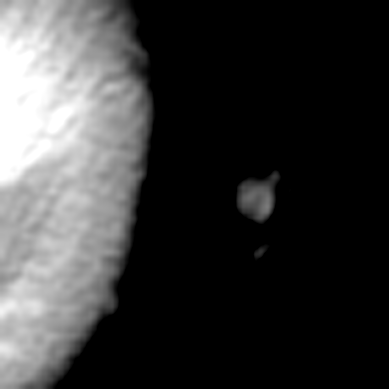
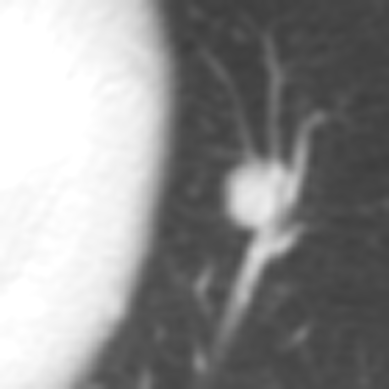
Chest CT, magnified axial image, mediastinal window, then lung window.
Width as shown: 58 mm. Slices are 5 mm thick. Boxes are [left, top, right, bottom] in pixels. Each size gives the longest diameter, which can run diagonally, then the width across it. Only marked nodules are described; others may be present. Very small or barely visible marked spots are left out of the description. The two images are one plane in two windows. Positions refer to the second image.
There is a solid nodule in the lung, surrounded by aerated lung, measuring about 14 x 12 mm. Location on the image: [222, 150, 305, 236].